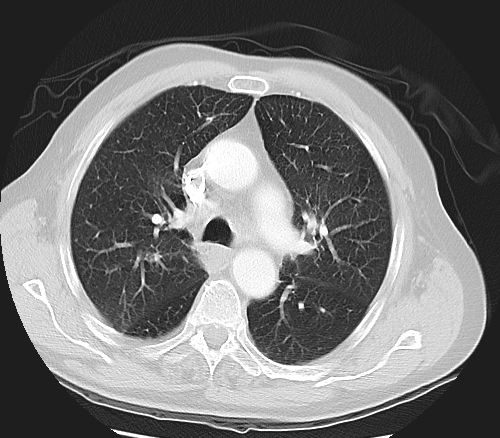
CT of the lungs with intravenous contrast, series of four axial images, cranial to caudal, lung window settings.
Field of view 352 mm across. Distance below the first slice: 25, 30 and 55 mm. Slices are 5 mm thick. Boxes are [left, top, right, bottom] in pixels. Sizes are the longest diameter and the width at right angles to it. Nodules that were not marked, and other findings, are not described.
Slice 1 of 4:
No nodule is recorded at this level.
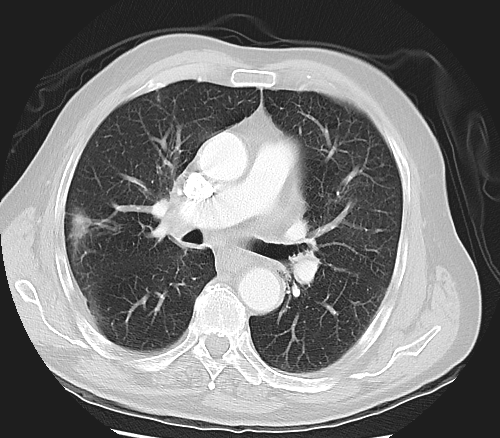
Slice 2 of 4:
Solid nodule in the right mid zone, about 20 x 12 mm. Location on the image: [71, 213, 91, 240].
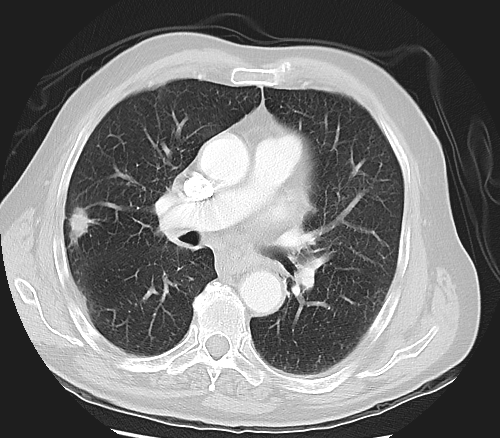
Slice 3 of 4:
About 21 x 14 mm here. It is largest on this slice. It lies within [70, 209, 88, 237].
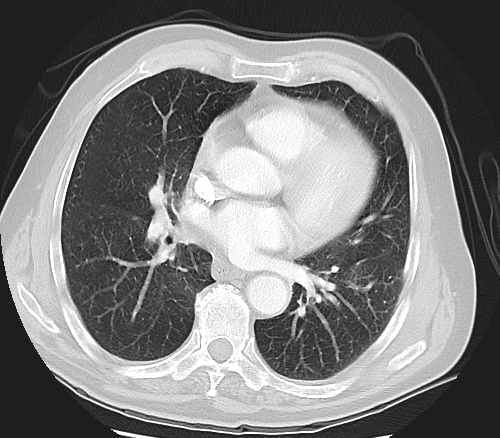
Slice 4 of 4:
No marked nodule on this slice.
Conclusion: Solid nodule in the right mid zone, up to 21 mm on these images.